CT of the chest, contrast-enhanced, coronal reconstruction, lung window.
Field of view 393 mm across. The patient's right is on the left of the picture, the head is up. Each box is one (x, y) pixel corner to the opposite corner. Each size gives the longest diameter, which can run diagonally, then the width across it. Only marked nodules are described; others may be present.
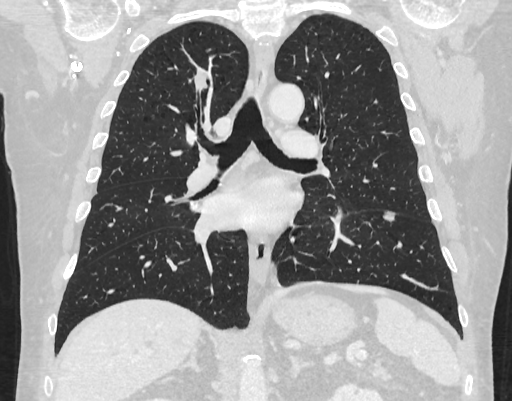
A solid nodule is seen in the right upper lobe; it measures about 1.8 x 1.2 cm on this plane. It is of uniform soft-tissue density and hides the vessels within it. Location on the image: (194, 68) to (207, 90).